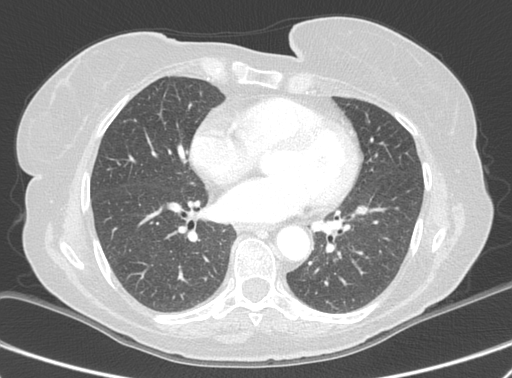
CT of the lungs, transverse slice, lung window settings.
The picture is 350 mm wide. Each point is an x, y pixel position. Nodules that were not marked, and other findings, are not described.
On this image: Nodule in the left lung, posteriorly, about 3 mm. This slice passes near its upper edge. It lies at (335, 260).